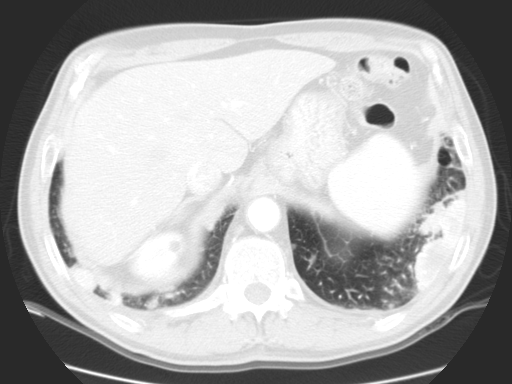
CT of the chest, transverse slice, lung window (level -550, width 1400 HU).
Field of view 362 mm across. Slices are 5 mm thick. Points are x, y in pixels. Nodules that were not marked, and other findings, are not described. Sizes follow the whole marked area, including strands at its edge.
- Findings: At least six lesions are seen on this slice. (1) Solid nodule, 2.3 x 1.1 cm, in the right basal lung, posteriorly, at (79, 271). (2) 1.8 x 1.0 cm solid nodule in the basal zone of the right lung, posteriorly, at (110, 295). (3) 2.2 x 0.8 cm irregular nodule or cluster of touching nodules in the right basal lung, posteriorly, at (153, 303). (4) Nodule, 0.4 x 0.3 cm, in the left basal lung, at (294, 246). (5) 0.4 x 0.3 cm nodule in the left basal lung, posterior, abutting the pleura, at (392, 305). (6) 7.7 x 3.0 cm solid lesion in the left basal zone, at (449, 220).